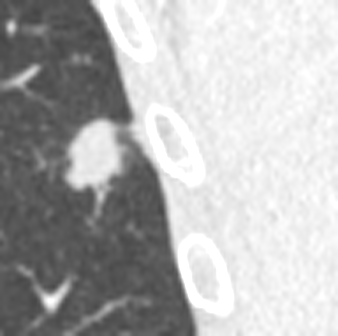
CT of the lungs, magnified coronal reformat, lung window (level -600, width 1500 HU).
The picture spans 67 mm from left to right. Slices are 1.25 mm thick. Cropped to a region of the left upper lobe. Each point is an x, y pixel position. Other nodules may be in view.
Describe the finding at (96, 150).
Solid nodule in the left upper lobe, about 15 by 11 mm. It is of uniform soft-tissue density and hides the vessels within it.